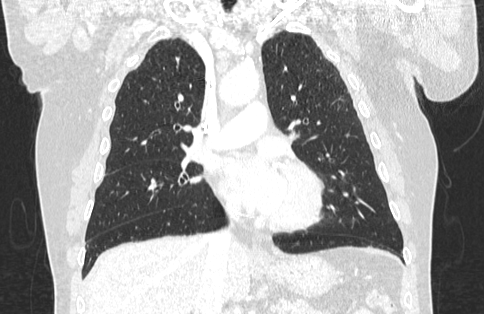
CT of the lungs, coronal reformat, lung window settings.
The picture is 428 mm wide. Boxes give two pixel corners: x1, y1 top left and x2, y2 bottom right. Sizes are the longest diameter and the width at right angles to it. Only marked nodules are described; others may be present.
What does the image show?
There is a solid lesion in the left lung, measuring about 0.9 x 0.6 cm.
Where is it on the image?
Its bounding box is x1=289 y1=133 x2=299 y2=139.